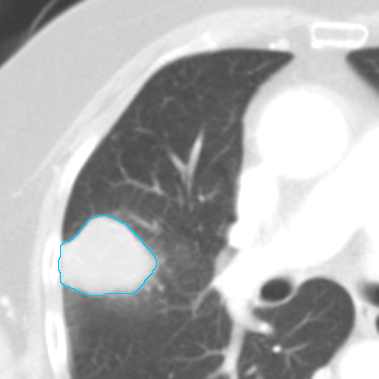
Chest CT, magnified transverse slice, lung window settings.
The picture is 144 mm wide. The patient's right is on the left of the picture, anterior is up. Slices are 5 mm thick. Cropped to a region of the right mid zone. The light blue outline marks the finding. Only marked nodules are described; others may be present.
Description: A solid lung mass is seen in the right mid zone, abutting the pleura; it measures about 3.6 x 3.0 cm on this slice.
Conclusion: Solid lung mass in the mid zone of the right lung, 3.6 cm.